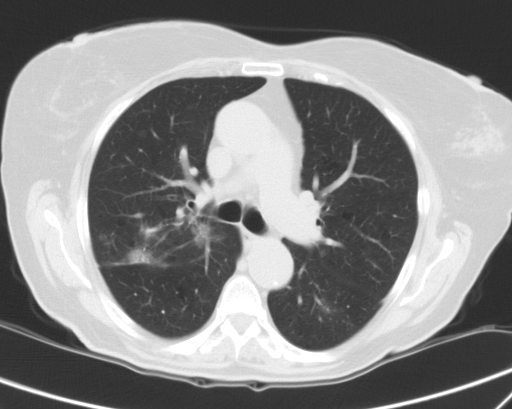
Thoracic CT, an overview slice, then enlarged views.
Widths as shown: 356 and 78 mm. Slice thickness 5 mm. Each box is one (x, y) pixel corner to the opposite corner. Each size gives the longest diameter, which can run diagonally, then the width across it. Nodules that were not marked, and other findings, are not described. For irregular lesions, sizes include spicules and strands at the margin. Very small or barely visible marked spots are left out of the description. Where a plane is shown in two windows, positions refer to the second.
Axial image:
At least two lesions are seen on this slice. (1) 33 x 14 mm irregular mass or group of merging nodules in the right upper lung, posteriorly, within (120, 248) to (166, 267). (2) Nodule, 17 x 13 mm, in the right lung, surrounded by aerated lung, within (192, 222) to (210, 246).
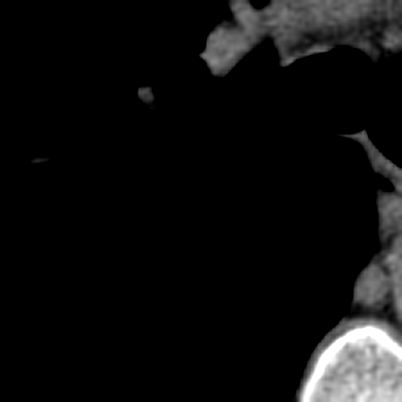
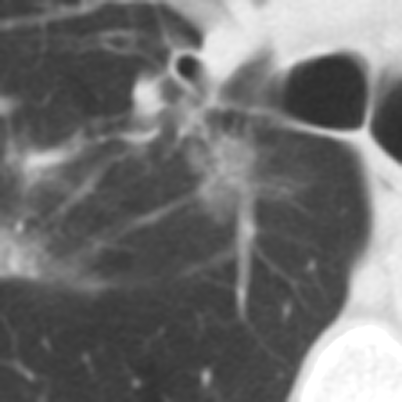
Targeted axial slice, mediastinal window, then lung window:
A nodule is seen in the lung, surrounded by aerated lung; it measures about 17 x 13 mm on this slice. Its bounding box is (190, 129) to (257, 218).
Impression: Multiple pulmonary lesions in the right lung.